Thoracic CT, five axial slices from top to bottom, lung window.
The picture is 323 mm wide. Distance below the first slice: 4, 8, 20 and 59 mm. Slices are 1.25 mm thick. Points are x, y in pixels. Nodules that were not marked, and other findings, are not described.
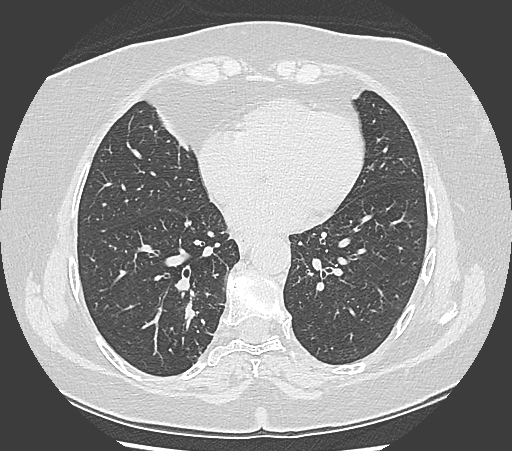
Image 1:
Solid nodule in the right lower zone, posterior, about 9 x 6 mm. Position: (190, 313).
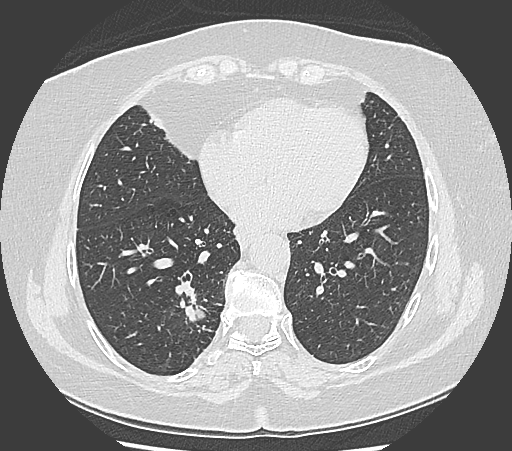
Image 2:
It measures about 14 x 9 mm on this slice. Position: (192, 314).
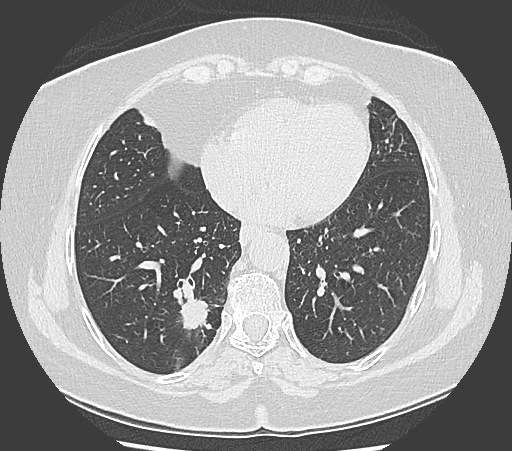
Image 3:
It measures about 22 x 17 mm on this slice. Location on the image: (195, 313).
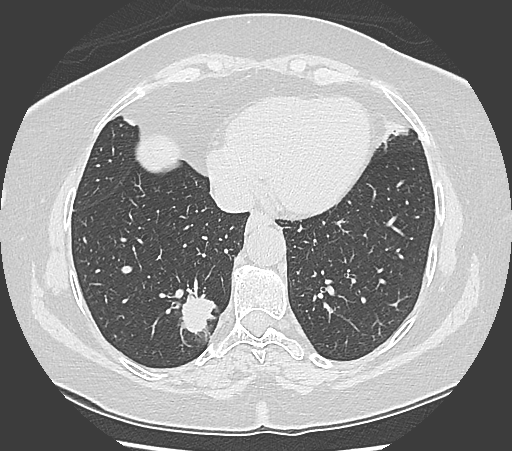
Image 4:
It measures about 24 x 20 mm on this slice. It is dense throughout, with no ground-glass part. Location on the image: (197, 312).
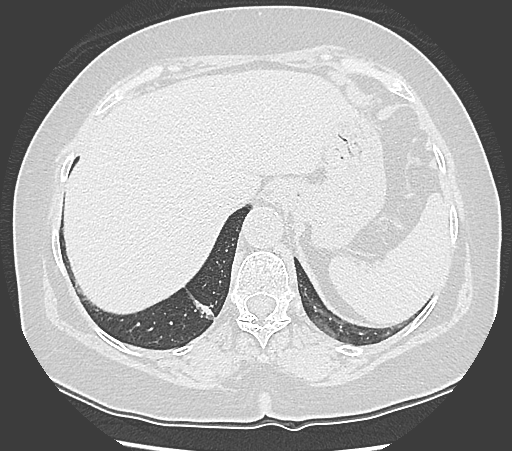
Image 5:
No marked nodule on this slice.
IMPRESSION: Solid nodule in the lower zone of the right lung, up to 24 mm on these images.